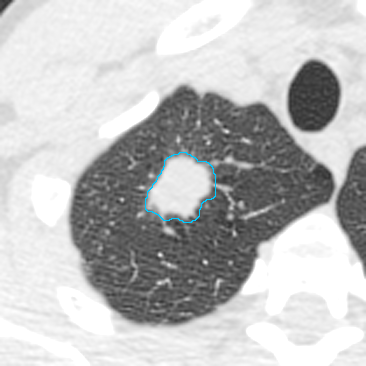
Thoracic CT, magnified axial slice, lung window.
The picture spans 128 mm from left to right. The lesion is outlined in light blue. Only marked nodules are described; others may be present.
On this image: There is a solid nodule in the lung, measuring about 2.6 x 2.2 cm.
IMPRESSION: 2.6 cm solid nodule in the lung.